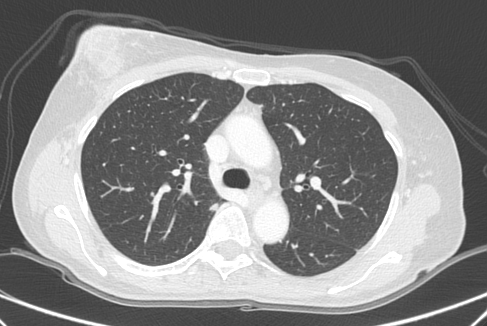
CT of the chest, six axial slices from top to bottom, lung window settings.
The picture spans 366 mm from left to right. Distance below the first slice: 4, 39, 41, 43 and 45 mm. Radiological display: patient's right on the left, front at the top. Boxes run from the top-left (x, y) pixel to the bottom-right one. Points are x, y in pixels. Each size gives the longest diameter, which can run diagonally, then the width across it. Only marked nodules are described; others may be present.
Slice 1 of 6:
A lung nodule is seen in the right upper lung; it measures about 0.9 x 0.5 cm on this slice. Position: (208, 203) to (218, 210).
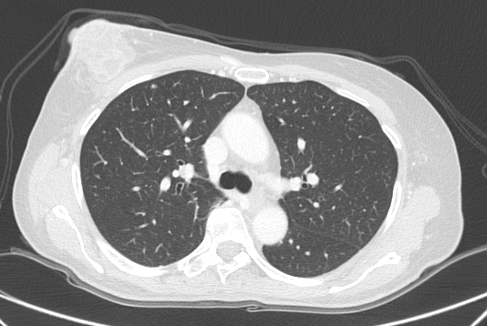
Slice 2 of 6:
There are two pulmonary nodules on this slice. (1) Lung nodule, 0.5 x 0.4 cm, in the right lung, anteriorly, peripheral, within (151, 84) to (157, 88). (2) 1.1 x 0.6 cm lung nodule in the right upper lung, against the mediastinum or hilum, within (212, 197) to (223, 208).
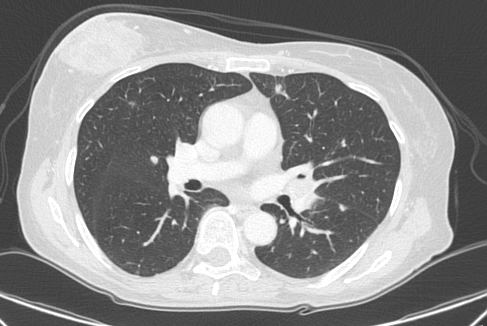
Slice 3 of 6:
This slice shows four pulmonary nodules. (1) 0.5 x 0.5 cm lung nodule in the right mid lung, anteriorly, within (129, 101) to (135, 107). (2) Lung nodule, 0.7 x 0.6 cm, in the right mid zone, within (150, 157) to (158, 165). (3) Solid lung nodule, 0.7 x 0.5 cm, in the left mid lung, anteriorly, at (278, 89). (4) 0.7 x 0.5 cm lung nodule in the left mid zone, away from the chest wall, within (339, 202) to (346, 211).
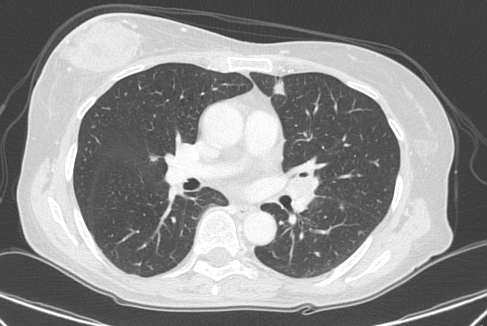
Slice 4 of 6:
This slice shows three pulmonary nodules. (1) Lung nodule, 0.8 x 0.4 cm, in the mid zone of the right lung, within (149, 157) to (159, 162). (2) Solid lung nodule, 1.2 x 0.9 cm, in the left mid lung, anterior, within (274, 80) to (284, 94). (3) 0.5 x 0.3 cm lung nodule in the left mid zone, at (342, 206).
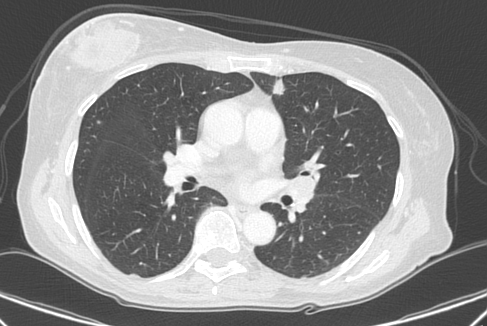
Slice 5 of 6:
Two nodules are seen on this slice. (1) 0.4 x 0.2 cm lung nodule in the right mid lung, anterior, at (98, 122). (2) Solid lung nodule, 1.4 x 1.1 cm, in the left mid zone, anteriorly, within (271, 78) to (285, 95).
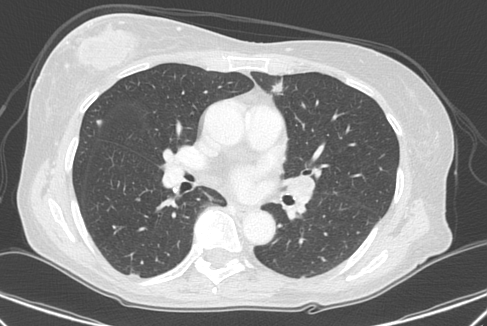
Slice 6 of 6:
There are three pulmonary nodules on this slice. (1) 0.7 x 0.5 cm lung nodule in the mid zone of the right lung, anteriorly, close to the pleura, within (95, 119) to (101, 128). (2) 0.5 x 0.5 cm lung nodule in the right mid zone, surrounded by aerated lung, within (134, 196) to (140, 201). (3) Solid lung nodule, 1.6 x 1.0 cm, in the left mid zone, anterior, within (271, 75) to (283, 94).
Conclusion: Multiple pulmonary nodules in both lungs.